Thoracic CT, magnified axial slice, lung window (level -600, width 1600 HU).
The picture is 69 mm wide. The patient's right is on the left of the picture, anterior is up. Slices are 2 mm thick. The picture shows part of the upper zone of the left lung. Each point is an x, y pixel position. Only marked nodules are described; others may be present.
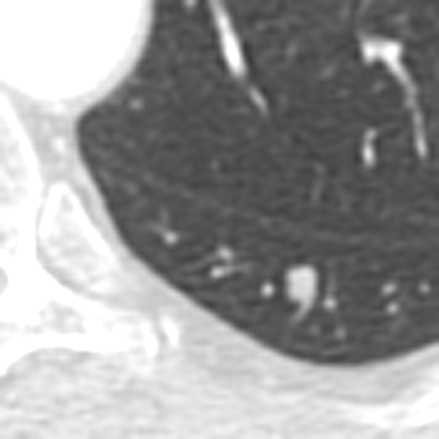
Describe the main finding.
Solid nodule in the upper zone of the left lung, about 5 mm.
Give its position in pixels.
Location on the image: (305, 280).